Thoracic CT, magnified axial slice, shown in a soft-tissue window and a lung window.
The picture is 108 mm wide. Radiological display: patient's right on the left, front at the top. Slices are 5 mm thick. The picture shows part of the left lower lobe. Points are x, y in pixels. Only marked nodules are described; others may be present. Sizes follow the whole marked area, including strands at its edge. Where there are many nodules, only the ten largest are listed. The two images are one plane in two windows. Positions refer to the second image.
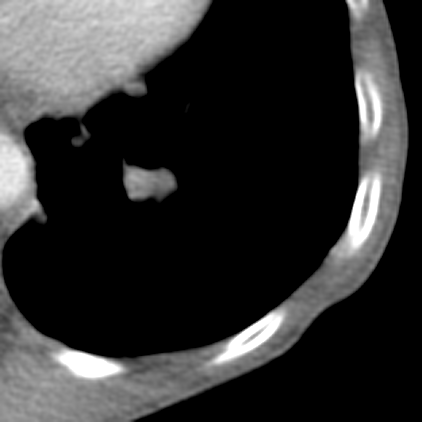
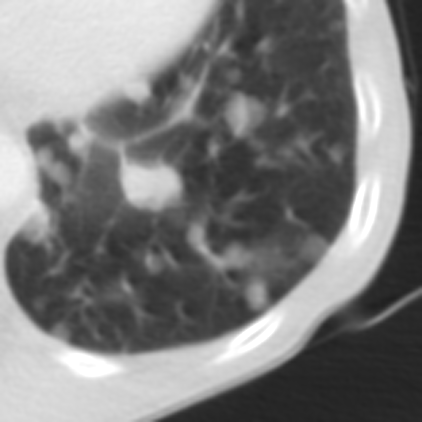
FINDINGS: Numerous pulmonary nodules are seen on this slice. (1) Nodule, 10 by 8 mm, in the left lung, against the costal pleura, at (37, 227). (2) 12 by 6 mm nodule in the left lung, at (61, 173). (3) 7 mm nodule in the left lung, at (78, 142). (4) 8 by 6 mm nodule in the left lung, at (140, 96). (5) Solid nodule, 18 by 15 mm, in the left lower lobe, surrounded by aerated lung, at (145, 185). (6) 6 mm nodule in the left lung, at (154, 264). (7) 18 by 10 mm irregular nodule or cluster of touching nodules in the left lung, at (235, 259). (8) Nodule, 12 by 11 mm, in the left lung, away from the chest wall, at (244, 114). (9) Nodule, 8 mm, in the left lung, at (256, 296). (10) 8 mm nodule in the left lung, at (314, 246).
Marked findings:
Multiple pulmonary nodules, up to 18 mm here.